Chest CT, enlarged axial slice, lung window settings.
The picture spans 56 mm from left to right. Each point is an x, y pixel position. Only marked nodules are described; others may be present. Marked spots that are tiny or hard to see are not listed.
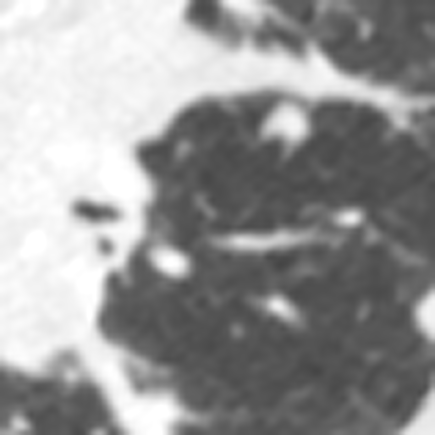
There is a solid nodule in the lung, measuring about 0.4 x 0.4 cm. It is larger on the slices above. It lies at (290, 123).